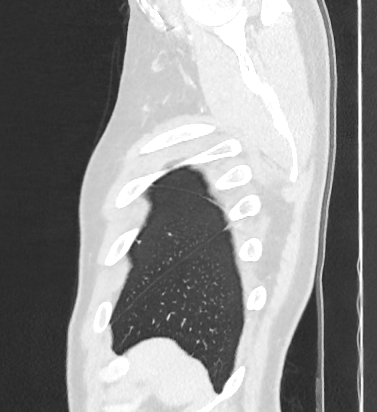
CT of the chest, contrast-enhanced, sagittal reconstruction, lung window (level -550, width 1400 HU).
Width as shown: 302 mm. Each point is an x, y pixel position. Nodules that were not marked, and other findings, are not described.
{"findings": "A nodule is seen in the lung; it measures about 3 mm on this plane.", "position": "(170, 234)."}